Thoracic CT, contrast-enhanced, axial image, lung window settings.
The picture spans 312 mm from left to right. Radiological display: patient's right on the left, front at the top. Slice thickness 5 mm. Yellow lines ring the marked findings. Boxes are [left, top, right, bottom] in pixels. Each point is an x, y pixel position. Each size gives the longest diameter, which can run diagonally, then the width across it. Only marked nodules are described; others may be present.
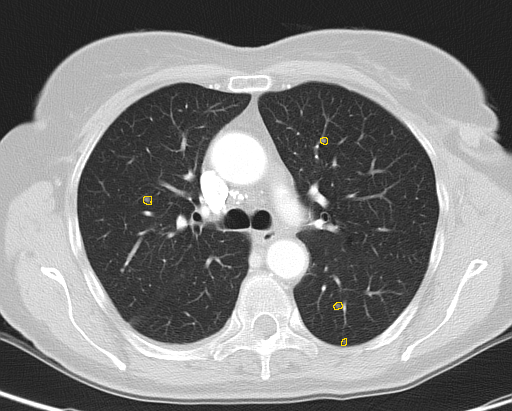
Description: Four nodules are seen on this slice. (1) 0.5 x 0.4 cm pulmonary nodule in the right lung, surrounded by aerated lung, within [144, 197, 150, 203]. (2) 0.4 x 0.3 cm pulmonary nodule in the left lung, anteriorly, away from the chest wall, at (324, 140). (3) Pulmonary nodule, 0.5 x 0.3 cm, in the left lung, posteriorly, away from the chest wall, within [334, 303, 341, 308]. (4) 0.4 x 0.2 cm pulmonary nodule in the left lung, posteriorly, in contact with the chest wall pleura, at (344, 341).
IMPRESSION: Multiple pulmonary nodules in both lungs, up to 0.5 cm here.